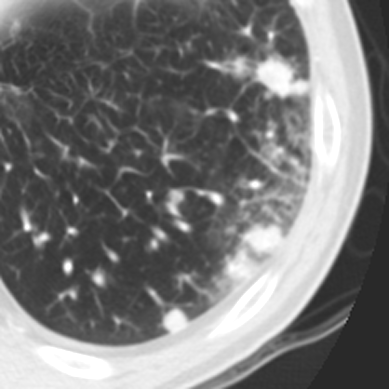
Thoracic CT, series of seven magnified axial images, cranial to caudal, lung window settings.
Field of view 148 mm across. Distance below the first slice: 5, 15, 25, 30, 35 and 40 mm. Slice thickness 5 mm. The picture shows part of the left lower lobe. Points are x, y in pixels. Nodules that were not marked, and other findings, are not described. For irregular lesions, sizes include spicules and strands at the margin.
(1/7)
This slice shows four pulmonary nodules. (1) Nodule, 10 by 9 mm, in the left lung, in contact with the chest wall pleura, at (175, 320). (2) Nodule, 8 by 6 mm, in the left lung, close to the pleura, at (244, 68). (3) 29 by 15 mm solid lesion in the left lower lobe, at (263, 236). (4) 21 by 15 mm nodule in the left lung, close to the pleura, at (275, 75).
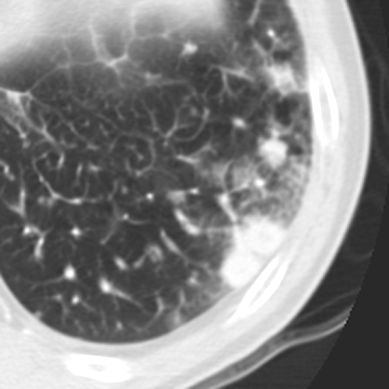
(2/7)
This slice shows three pulmonary lesions. (1) Solid lesion, 32 by 18 mm, in the left lower lobe, at (251, 243). (2) Solid lesion, 14 by 12 mm, in the left lower lobe, at (275, 152). (3) 14 by 13 mm nodule in the left lung, at (279, 79).
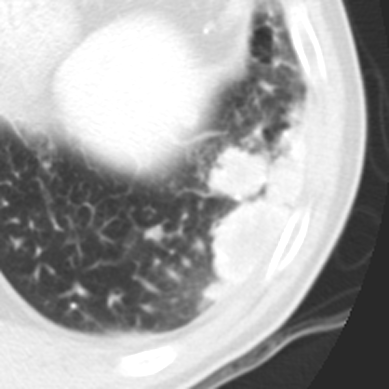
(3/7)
At least two lesions are seen on this slice. (1) Nodule, 7 by 5 mm, in the left lung, surrounded by aerated lung, at (156, 233). (2) Irregular mass or group of merging nodules, 65 by 35 mm, in the left lower lobe, at (238, 240).
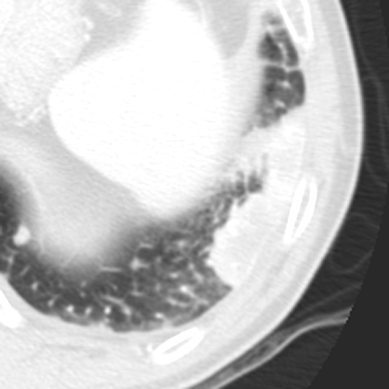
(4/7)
This slice shows six pulmonary lesions. (1) Nodule, 9 by 7 mm, in the left lung, at (24, 236). (2) 4 mm nodule in the left lung, surrounded by aerated lung, at (136, 266). (3) Nodule, 5 by 3 mm, in the left lung, at (182, 243). (4) 73 by 26 mm solid lesion in the left lower lobe, at (276, 153). (5) Nodule, 5 mm, in the left lung, peripheral, at (279, 103). (6) Nodule, 3 mm, in the left lung, close to the pleura, at (285, 84).
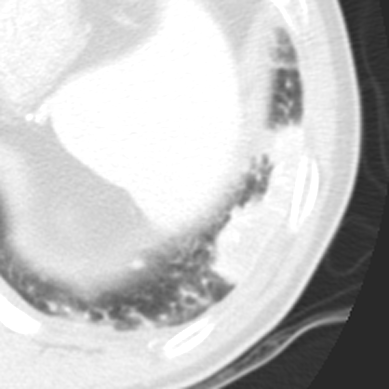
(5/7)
This slice shows three pulmonary lesions. (1) 3 mm nodule in the left lung, peripheral, at (32, 289). (2) Nodule, 4 mm, in the left lung, peripheral, at (204, 282). (3) Elongated, band-like lesion, 67 by 21 mm, in the left lower lobe, at (250, 227).
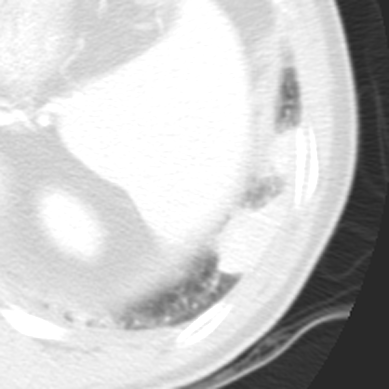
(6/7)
An elongated opacity is seen in the left lower lobe; it measures about 63 by 18 mm on this slice.
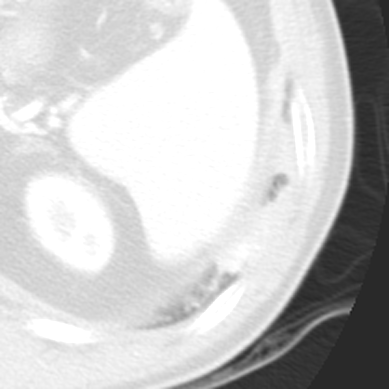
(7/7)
There are two pulmonary lesions on this slice. (1) 35 by 14 mm solid lesion in the left lower lobe, at (233, 254). (2) Elongated opacity, 25 by 8 mm, in the left lower lobe, at (283, 161).
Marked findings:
Multiple pulmonary lesions in the left lung.